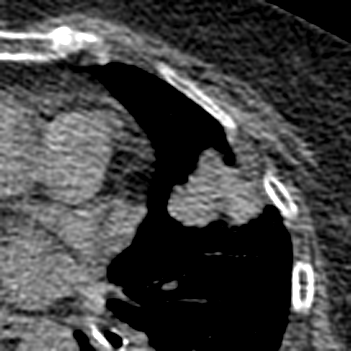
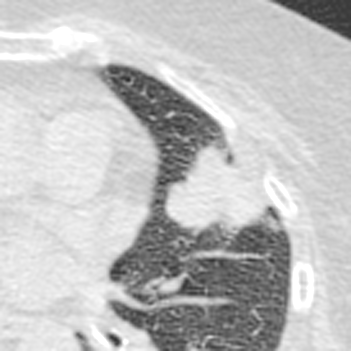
CT of the lungs, targeted axial image, mediastinal window, then lung window.
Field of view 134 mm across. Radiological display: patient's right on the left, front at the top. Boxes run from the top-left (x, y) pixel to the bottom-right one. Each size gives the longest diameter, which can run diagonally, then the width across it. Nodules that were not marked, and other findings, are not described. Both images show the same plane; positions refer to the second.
Findings: Solid mass in the lung, against the costal pleura, about 4.6 x 4.4 cm. It is of uniform soft-tissue density and hides the vessels within it. It is of soft-tissue attenuation, about 30 HU. Its bounding box is (164, 131) to (280, 240).
IMPRESSION: Solid mass in the lung, 4.6 cm.